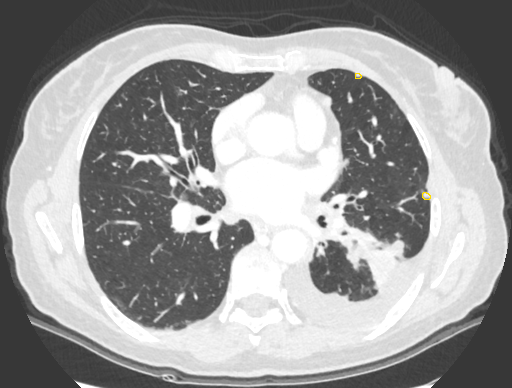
CT of the chest with intravenous contrast, axial image, lung window (level -600, width 1500 HU).
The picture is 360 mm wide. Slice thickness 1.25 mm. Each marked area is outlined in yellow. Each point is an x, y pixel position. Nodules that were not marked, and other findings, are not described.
Two nodules are seen on this slice. (1) 4 mm nodule in the left lung, anteriorly, against the costal pleura, at (357, 75). (2) 5 mm solid nodule in the left lung, at (426, 196).